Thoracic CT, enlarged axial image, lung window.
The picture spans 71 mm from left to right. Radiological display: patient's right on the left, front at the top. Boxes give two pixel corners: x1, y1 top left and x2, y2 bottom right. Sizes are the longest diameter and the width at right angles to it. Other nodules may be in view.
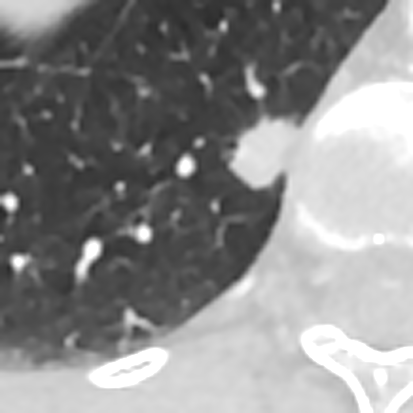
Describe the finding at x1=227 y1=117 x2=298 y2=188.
Solid nodule, about 15 by 11 mm.